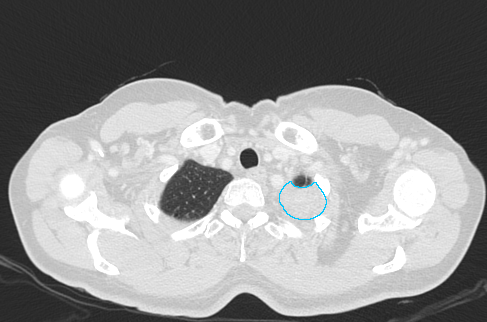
CT of the chest, contrast-enhanced, axial image, lung window settings.
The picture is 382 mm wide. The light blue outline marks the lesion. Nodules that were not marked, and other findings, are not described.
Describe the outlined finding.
A solid mass is seen in the left upper lobe; it measures about 36 by 30 mm on this slice.